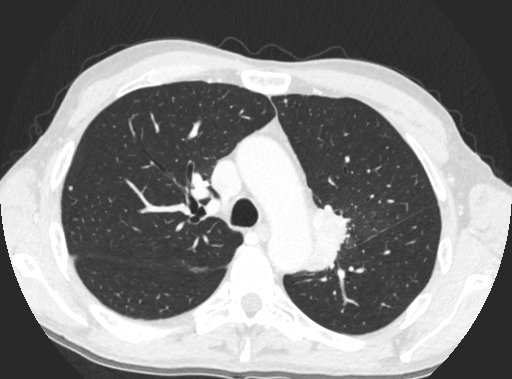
CT of the lungs with intravenous contrast, transverse slice, lung window settings.
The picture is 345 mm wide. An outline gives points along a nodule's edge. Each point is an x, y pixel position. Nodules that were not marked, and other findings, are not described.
Two lesions are seen on this slice. (1) 3 mm pulmonary nodule in the upper zone of the right lung, subpleural, at (71, 188). (2) Solid mass, 43 by 29 mm, in the left upper lobe, outline 329,210 318,210 314,216 315,248 309,261 304,266 307,269 317,270 331,264 336,256 338,246 344,238 346,220 341,216 335,216.